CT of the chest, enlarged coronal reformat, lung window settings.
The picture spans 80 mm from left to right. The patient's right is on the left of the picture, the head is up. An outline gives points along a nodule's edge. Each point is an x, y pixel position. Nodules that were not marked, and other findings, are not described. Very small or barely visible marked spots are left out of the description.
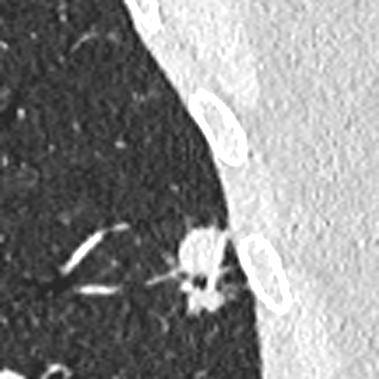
A solid nodule is seen in the lung; it measures about 13 x 11 mm on this plane. It is dense throughout, with no ground-glass part. Outline: (181, 242) (174, 258) (177, 271) (223, 270) (229, 245) (224, 232) (192, 231).